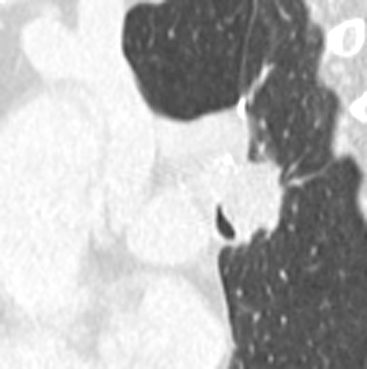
CT of the lungs, magnified sagittal reformat, lung window (level -600, width 1600 HU).
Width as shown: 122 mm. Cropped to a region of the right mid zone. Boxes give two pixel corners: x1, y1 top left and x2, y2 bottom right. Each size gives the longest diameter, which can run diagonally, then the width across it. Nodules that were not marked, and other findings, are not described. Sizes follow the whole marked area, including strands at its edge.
Findings: An irregularly shaped solid lung mass is seen in the right mid zone; it measures about 3.1 x 2.7 cm on this plane. It is of uniform soft-tissue density and hides the vessels within it. Position: x1=197 y1=165 x2=284 y2=242.